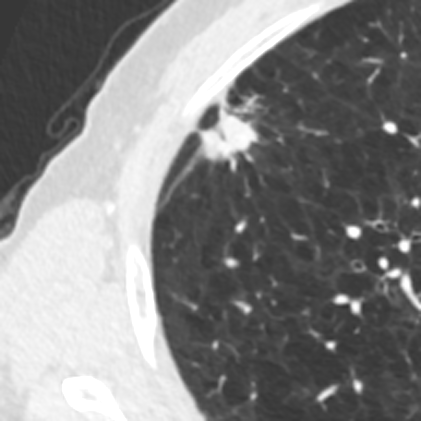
Chest CT, six magnified axial slices from top to bottom, lung window.
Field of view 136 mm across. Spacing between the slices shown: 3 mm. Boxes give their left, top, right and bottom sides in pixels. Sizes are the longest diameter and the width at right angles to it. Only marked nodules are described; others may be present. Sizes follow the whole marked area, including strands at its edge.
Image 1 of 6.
An irregular nodule or cluster of touching nodules is seen in the lung; it measures about 1.7 x 1.4 cm on this slice. Position: left=203, top=111, right=254, bottom=156.
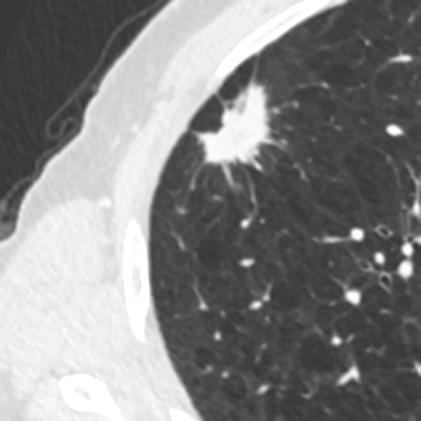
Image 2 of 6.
Irregular nodule or cluster of touching nodules in the lung, about 2.8 x 1.8 cm. Position: left=202, top=87, right=265, bottom=160.
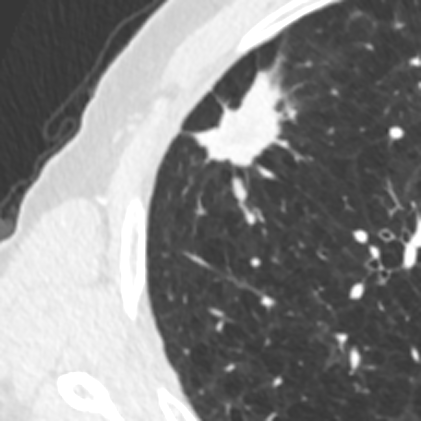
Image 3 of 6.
Group of merging nodules or irregular mass in the lung, peripheral, about 3.2 x 2.2 cm. It is of uniform soft-tissue density and hides the vessels within it. Its bounding box is left=197, top=74, right=278, bottom=163.
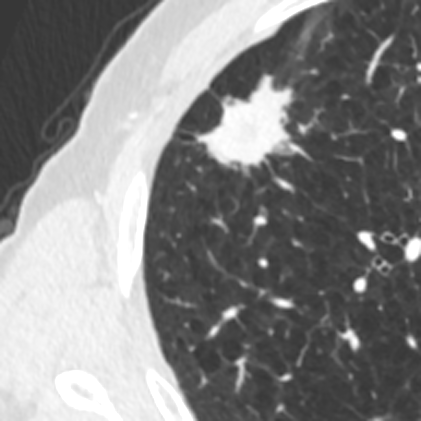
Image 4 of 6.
There is an irregular mass or group of merging nodules in the lung, subpleural, measuring about 3.2 x 2.2 cm. Position: left=202, top=79, right=289, bottom=163.
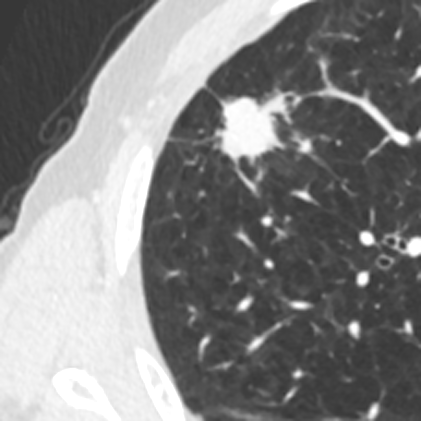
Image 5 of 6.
Cluster of touching nodules or irregular nodule in the lung, about 2.5 x 2.0 cm. It lies within left=223, top=97, right=283, bottom=156.
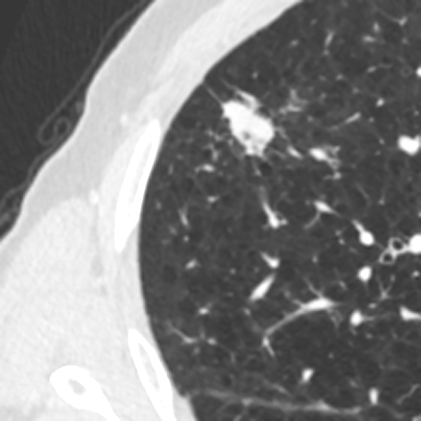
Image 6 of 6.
This slice shows a solid nodule of about 1.8 x 1.0 cm in the lung. Its bounding box is left=225, top=103, right=272, bottom=141.
Impression: Solid mass in the lung, up to 3.2 cm on these images.